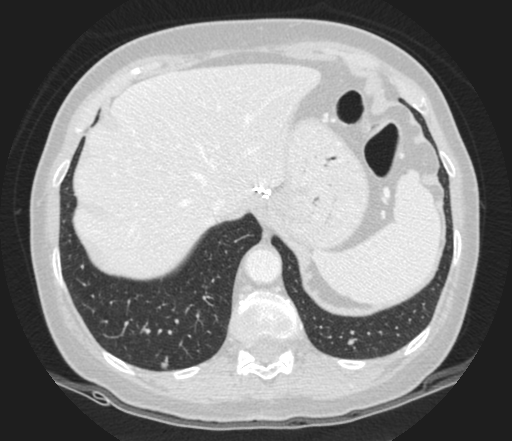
CT of the lungs, contrast-enhanced, whole-chest slice followed by magnified views.
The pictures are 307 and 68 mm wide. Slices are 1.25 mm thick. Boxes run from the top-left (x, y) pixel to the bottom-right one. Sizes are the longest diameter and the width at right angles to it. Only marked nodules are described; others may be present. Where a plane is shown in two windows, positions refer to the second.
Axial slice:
There is a nodule in the right lower lobe, posterior, measuring about 4 mm. Its bounding box is (161, 363) to (167, 368).
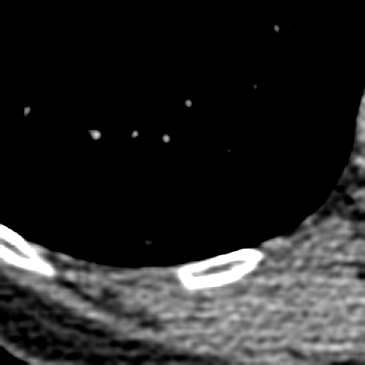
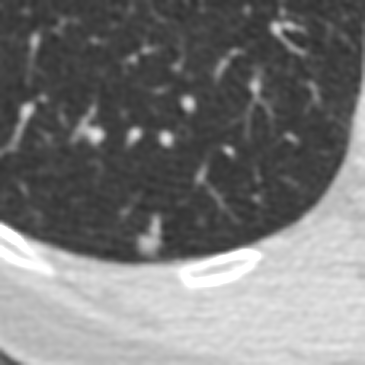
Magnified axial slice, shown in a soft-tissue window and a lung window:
There is a nodule in the lung, measuring about 4 mm. It lies within (138, 237) to (159, 255).
Summary: Nodule in the right lower lobe. It measures 4 mm on its widest slice and 3 mm from top to bottom, volume about 34 mm³.